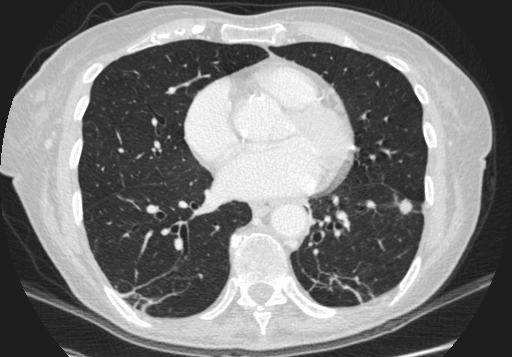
Thoracic CT with intravenous contrast, series of six axial images, cranial to caudal, lung window (level -450, width 1500 HU).
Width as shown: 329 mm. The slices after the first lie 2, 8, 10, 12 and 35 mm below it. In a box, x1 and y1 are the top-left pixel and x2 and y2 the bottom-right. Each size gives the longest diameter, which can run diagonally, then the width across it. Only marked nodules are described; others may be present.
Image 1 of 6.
A solid nodule is seen in the left lower lobe; it measures about 8 by 6 mm on this slice. It is larger on the slices below. It lies within x1=401 y1=201 x2=410 y2=212.
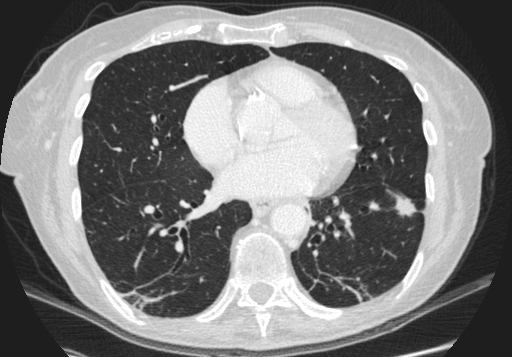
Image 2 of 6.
Solid nodule in the left lower lobe, about 13 by 10 mm. Location on the image: x1=397 y1=198 x2=415 y2=214.
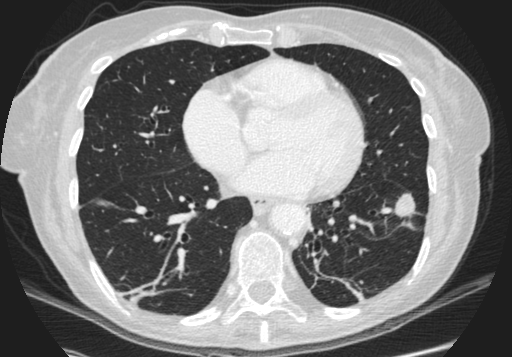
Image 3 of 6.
A solid nodule is seen in the left lower lobe, close to the pleura; it measures about 15 by 11 mm on this slice. It is of uniform soft-tissue density and hides the vessels within it. Position: x1=397 y1=195 x2=413 y2=216.
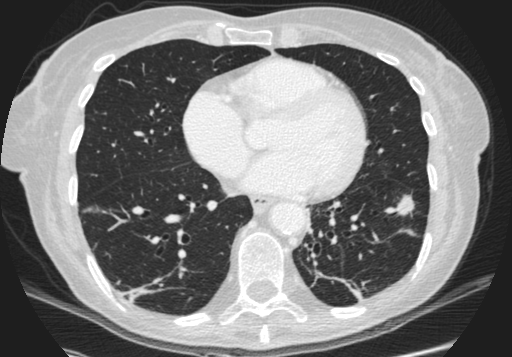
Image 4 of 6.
This slice shows a solid nodule of about 12 by 9 mm in the left lower lobe. Location on the image: x1=399 y1=197 x2=413 y2=214.
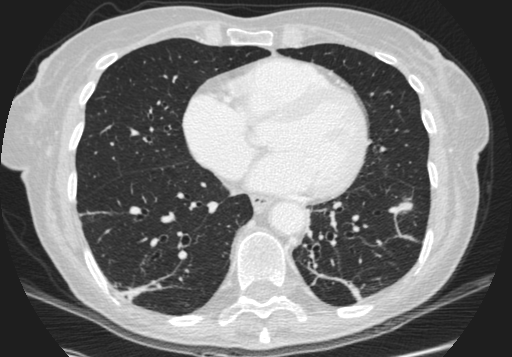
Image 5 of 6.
Solid nodule in the left lower lobe, about 7 by 4 mm. It is larger on the slices above. Location on the image: x1=401 y1=204 x2=411 y2=208.
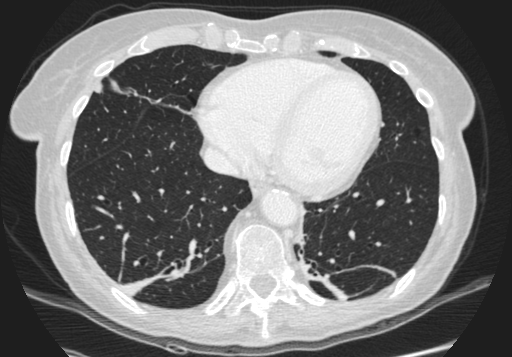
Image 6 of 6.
No marked nodule on this slice.
Conclusion: Solid nodule in the left lower lobe, up to 15 mm on these images.